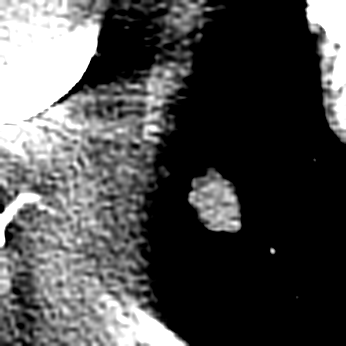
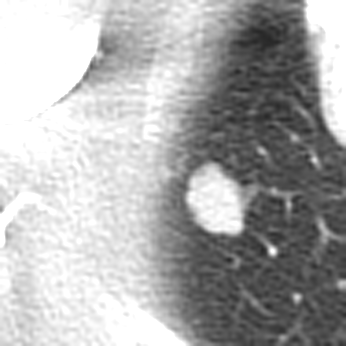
CT of the lungs, targeted axial image, shown in a soft-tissue window and a lung window.
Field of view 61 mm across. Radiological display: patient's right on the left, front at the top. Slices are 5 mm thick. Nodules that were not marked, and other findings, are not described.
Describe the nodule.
A solid nodule is seen in the lung, close to the pleura; it measures about 15 x 11 mm on this slice.
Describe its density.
It is of uniform soft-tissue density and hides the vessels within it. On the soft-tissue window it remains visible, about 50 HU.